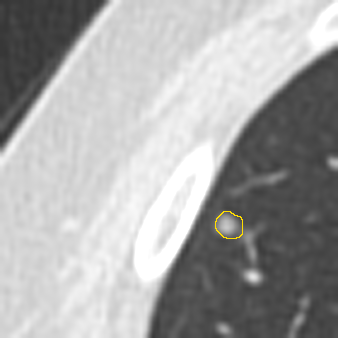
Chest CT, enlarged axial slice, lung window settings.
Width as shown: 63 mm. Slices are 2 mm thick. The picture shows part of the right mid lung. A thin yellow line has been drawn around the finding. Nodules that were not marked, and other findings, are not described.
FINDINGS: This slice shows a lung nodule of about 5 mm in the right mid zone.